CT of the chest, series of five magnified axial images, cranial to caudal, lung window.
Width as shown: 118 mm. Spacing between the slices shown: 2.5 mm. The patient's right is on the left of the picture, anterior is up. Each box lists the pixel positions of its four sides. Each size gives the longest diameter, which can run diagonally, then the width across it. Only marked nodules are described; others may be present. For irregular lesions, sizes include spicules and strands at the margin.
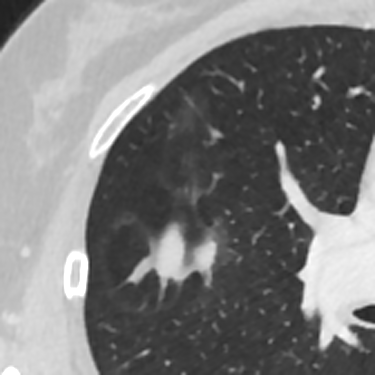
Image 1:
A solid mass is seen in the lung; it measures about 3.0 x 2.4 cm on this slice. Its bounding box is left=127, top=225, right=216, bottom=291.
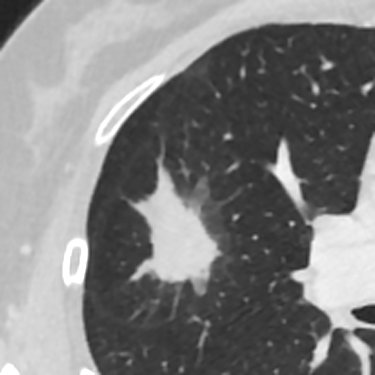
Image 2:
The mass measures about 4.0 x 3.1 cm here. It lies within left=130, top=163, right=222, bottom=285.
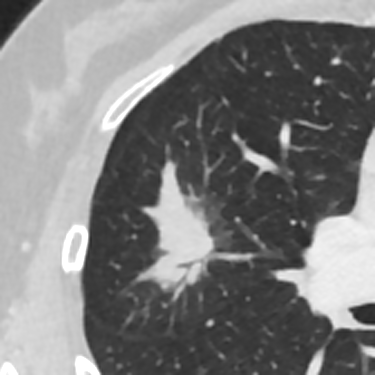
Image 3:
It measures about 4.4 x 2.6 cm on this slice. Its bounding box is left=137, top=157, right=220, bottom=296.
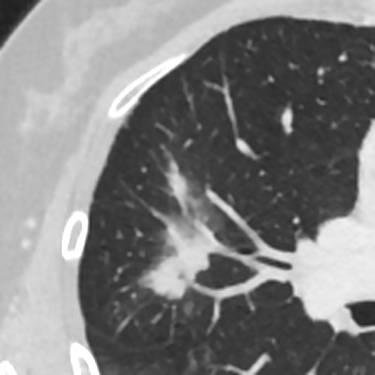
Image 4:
About 4.1 x 3.0 cm here. Position: left=132, top=170, right=220, bottom=300.
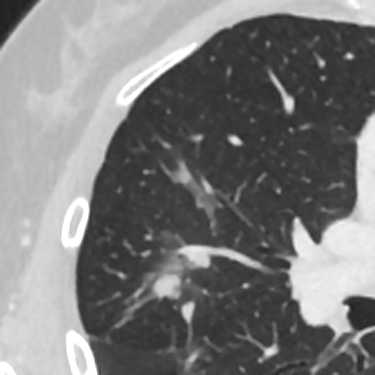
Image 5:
About 1.0 x 0.7 cm here. It lies within left=147, top=275, right=178, bottom=298.
IMPRESSION: Solid mass in the lung, up to 4.4 cm on these images.